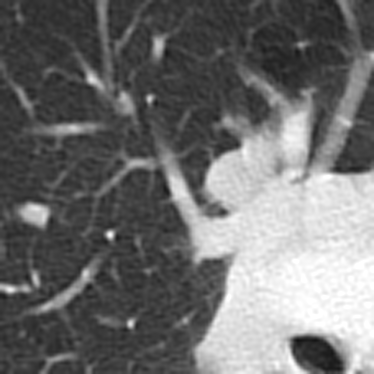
Chest CT, targeted axial image, lung window (level -450, width 1500 HU).
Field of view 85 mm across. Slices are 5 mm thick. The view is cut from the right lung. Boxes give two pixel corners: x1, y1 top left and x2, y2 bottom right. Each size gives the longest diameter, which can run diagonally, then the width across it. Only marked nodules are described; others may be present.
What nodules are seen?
This slice shows two pulmonary nodules. (1) 8 x 6 mm nodule in the right lung, surrounded by aerated lung, within x1=17 y1=203 x2=51 y2=227. (2) 20 x 14 mm solid nodule in the right lung, within x1=203 y1=135 x2=275 y2=212.